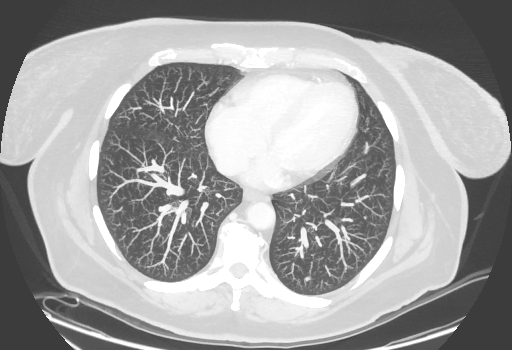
CT of the chest with intravenous contrast, axial maximum intensity projection, 10 mm slab, lung window (level -600, width 1600 HU).
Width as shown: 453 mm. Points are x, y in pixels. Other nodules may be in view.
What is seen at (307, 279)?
Nodule in the left lower lobe, posteriorly, about 7 x 5 mm.